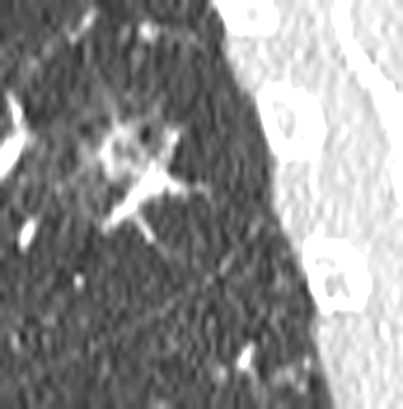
CT of the lungs, enlarged sagittal reformatted image, lung window (level -600, width 1600 HU).
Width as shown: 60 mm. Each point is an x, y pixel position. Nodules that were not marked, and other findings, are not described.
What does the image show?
There is a subsolid nodule in the lung, measuring about 1.0 x 0.9 cm.
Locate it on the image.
Position: (120, 142).